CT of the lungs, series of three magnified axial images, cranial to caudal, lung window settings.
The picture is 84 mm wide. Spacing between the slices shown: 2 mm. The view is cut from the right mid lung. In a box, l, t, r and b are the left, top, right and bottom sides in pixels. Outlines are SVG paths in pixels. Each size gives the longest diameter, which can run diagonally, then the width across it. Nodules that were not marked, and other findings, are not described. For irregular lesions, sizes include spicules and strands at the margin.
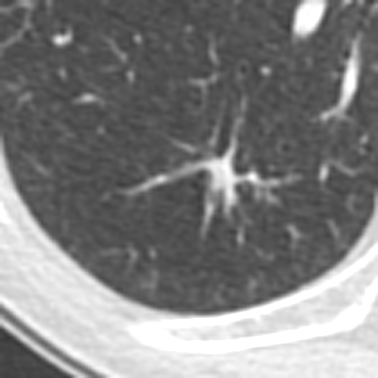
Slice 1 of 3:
Irregular nodule or cluster of touching nodules in the right mid lung, away from the chest wall, about 1.5 x 1.2 cm. Its bounding box is l=196, t=158, r=262, b=211.
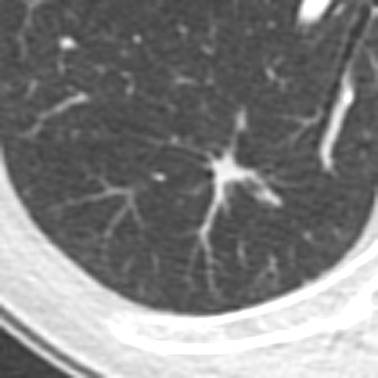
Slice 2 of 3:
Cluster of touching nodules or irregular nodule in the right mid zone, surrounded by aerated lung, about 1.3 x 1.0 cm. Outline: M234 151L209 164L216 175L213 200L221 207L229 186L265 178L263 169L242 165Z.
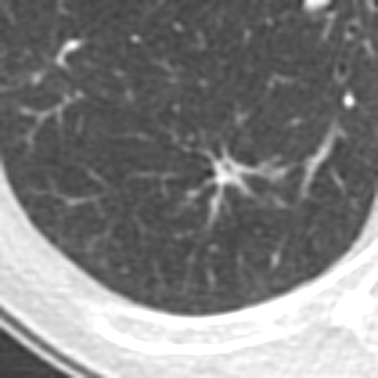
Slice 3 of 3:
This slice shows a solid pulmonary nodule of about 1.0 x 0.6 cm in the right mid lung. It lies within l=214, t=158, r=256, b=185.
Summary: Solid pulmonary nodule in the mid zone of the right lung, up to 1.5 cm on these images.